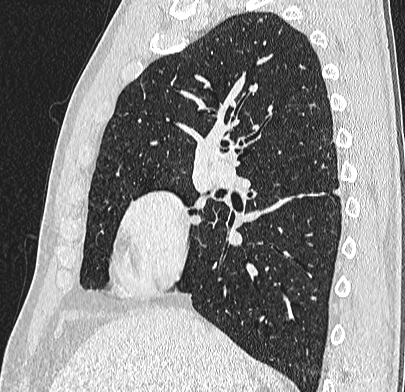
CT of the lungs with intravenous contrast, sagittal reformat, lung window (level -450, width 1500 HU).
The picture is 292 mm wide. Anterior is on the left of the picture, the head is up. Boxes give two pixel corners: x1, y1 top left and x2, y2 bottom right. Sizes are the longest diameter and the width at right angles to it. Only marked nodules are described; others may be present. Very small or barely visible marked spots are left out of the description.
- Findings: A solid nodule is seen in the lung; it measures about 9 mm on this plane.
- Position: It lies within x1=190 y1=215 x2=201 y2=223.
- Impression: Solid nodule in the lung, 8 mm in average diameter.